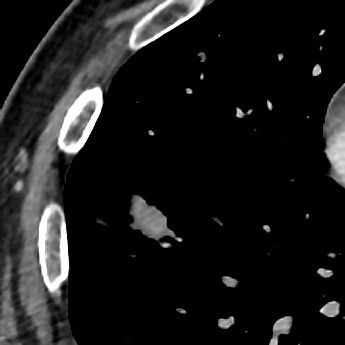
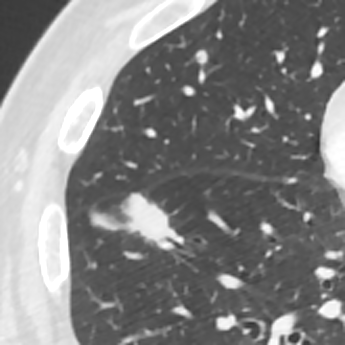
Chest CT, magnified axial image, mediastinal window, then lung window.
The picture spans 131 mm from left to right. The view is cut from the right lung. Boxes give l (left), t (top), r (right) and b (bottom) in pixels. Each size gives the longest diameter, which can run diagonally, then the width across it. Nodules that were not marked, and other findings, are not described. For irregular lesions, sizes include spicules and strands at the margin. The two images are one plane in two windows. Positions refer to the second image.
Description: This slice shows a group of merging nodules or irregular mass of about 3.7 x 1.8 cm in the right lung, subpleural. It lies about 9 mm from the chest wall pleura. It lies within l=90, t=192, r=183, b=252.